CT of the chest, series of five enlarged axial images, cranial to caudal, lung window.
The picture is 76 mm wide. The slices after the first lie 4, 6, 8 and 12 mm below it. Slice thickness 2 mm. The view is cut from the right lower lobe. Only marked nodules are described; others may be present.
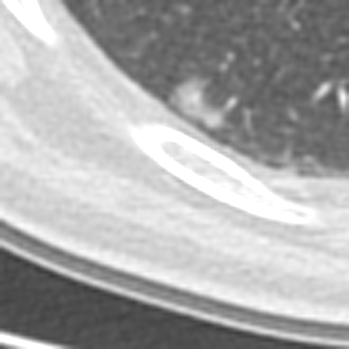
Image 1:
This slice shows a solid lung nodule of about 14 by 8 mm in the right lower lobe. This slice passes near its upper edge.
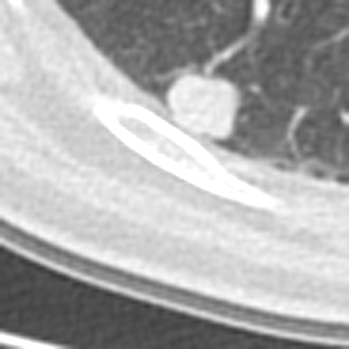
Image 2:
A rounded solid lung nodule is seen in the right lower lobe, against the costal pleura; it measures about 17 by 15 mm on this slice. It is of uniform soft-tissue density and hides the vessels within it.
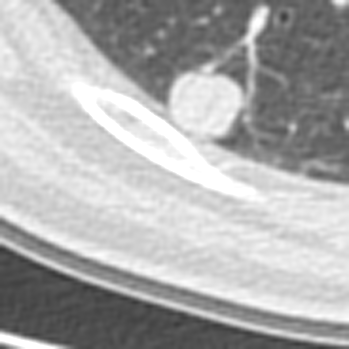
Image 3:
Solid lung nodule in the right lower lobe, in contact with the chest wall pleura, about 16 by 14 mm.
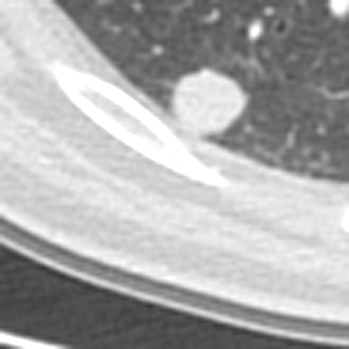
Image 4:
There is a round solid lung nodule in the right lower lobe, against the costal pleura, measuring about 17 by 15 mm.
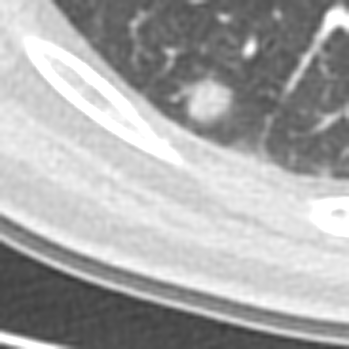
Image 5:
There is a solid lung nodule in the right lower lobe, measuring about 12 by 12 mm.
Summary: Solid lung nodule in the right lower lobe. It has a volume of about 2 mL and a craniocaudal extent of 14 mm.